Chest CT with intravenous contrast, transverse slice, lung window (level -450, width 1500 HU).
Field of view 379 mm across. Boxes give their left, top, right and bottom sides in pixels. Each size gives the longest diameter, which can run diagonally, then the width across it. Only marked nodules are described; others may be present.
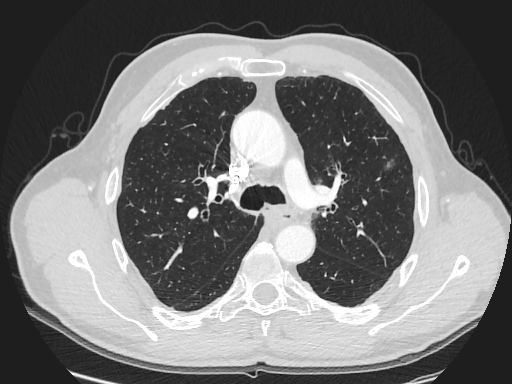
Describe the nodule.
This slice shows an irregular nodule or cluster of touching nodules of about 6 x 3 mm in the left upper lobe. This slice passes near its lower edge.
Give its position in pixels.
Its bounding box is left=387, top=159, right=393, bottom=166.